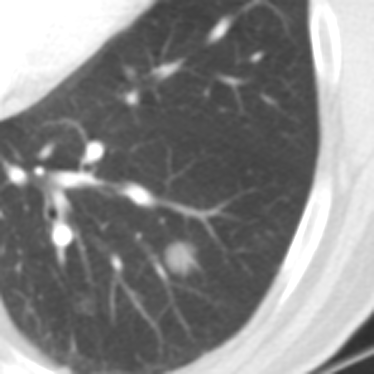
CT of the lungs, series of four enlarged axial images, cranial to caudal, lung window.
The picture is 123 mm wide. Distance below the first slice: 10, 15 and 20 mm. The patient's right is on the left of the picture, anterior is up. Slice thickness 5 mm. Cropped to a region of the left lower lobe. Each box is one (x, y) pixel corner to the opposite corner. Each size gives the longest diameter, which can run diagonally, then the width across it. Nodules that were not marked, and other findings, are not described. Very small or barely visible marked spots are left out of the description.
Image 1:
This slice shows a pulmonary nodule of about 13 x 12 mm in the left lower lobe, surrounded by aerated lung. It lies within (164, 243) to (199, 277).
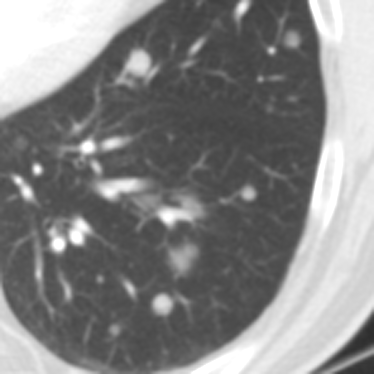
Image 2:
There are six pulmonary nodules on this slice. (1) Pulmonary nodule, 4 mm, in the left lung, within (106, 323) to (119, 335). (2) Pulmonary nodule, 12 x 9 mm, in the left lung, within (126, 45) to (153, 79). (3) 8 x 6 mm pulmonary nodule in the left lung, away from the chest wall, within (154, 294) to (173, 317). (4) 11 x 9 mm pulmonary nodule in the left lower lobe, within (170, 248) to (199, 277). (5) Pulmonary nodule, 5 mm, in the left lung, surrounded by aerated lung, within (240, 186) to (257, 200). (6) Pulmonary nodule, 8 mm, in the left lung, subpleural, within (283, 28) to (305, 51).
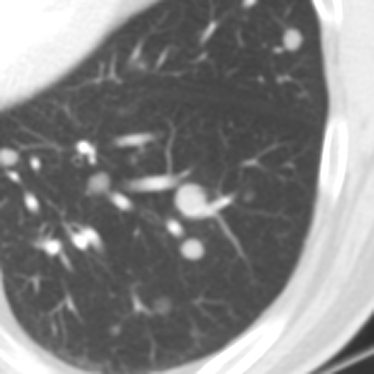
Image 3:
At least six nodules are seen on this slice. (1) Pulmonary nodule, 8 x 6 mm, in the left lung, within (87, 174) to (110, 194). (2) Pulmonary nodule, 5 mm, in the left lung, within (109, 324) to (120, 338). (3) 6 mm pulmonary nodule in the left lung, within (154, 296) to (171, 312). (4) 11 x 9 mm pulmonary nodule in the left lung, away from the chest wall, within (179, 184) to (204, 216). (5) 8 x 6 mm pulmonary nodule in the left lower lobe, within (182, 243) to (206, 257). (6) 12 x 8 mm cluster of touching nodules or irregular nodule in the left lung, subpleural, within (273, 30) to (305, 57).
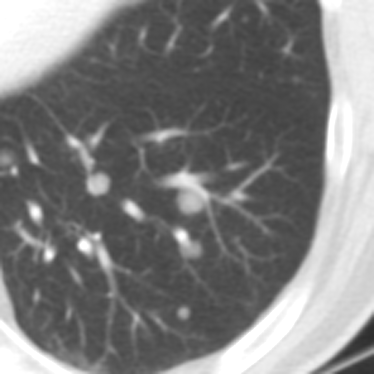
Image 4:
At least four nodules are seen on this slice. (1) 10 x 8 mm pulmonary nodule in the left lung, surrounded by aerated lung, within (86, 172) to (110, 199). (2) Pulmonary nodule, 6 mm, in the left lung, within (177, 306) to (191, 320). (3) Pulmonary nodule, 10 x 9 mm, in the left lung, away from the chest wall, within (177, 187) to (201, 214). (4) Pulmonary nodule, 9 mm, in the left lower lobe, within (179, 240) to (204, 262).
Impression: Multiple pulmonary nodules in the left lung.